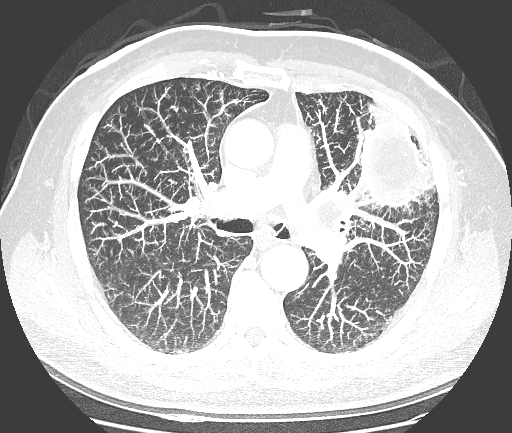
CT of the chest with intravenous contrast, axial MIP over 11 mm, lung window settings.
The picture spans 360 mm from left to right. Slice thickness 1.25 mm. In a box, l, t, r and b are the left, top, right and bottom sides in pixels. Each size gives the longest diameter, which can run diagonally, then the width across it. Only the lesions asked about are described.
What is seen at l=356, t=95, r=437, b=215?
Solid mass in the left mid lung, anterior, about 90 by 55 mm.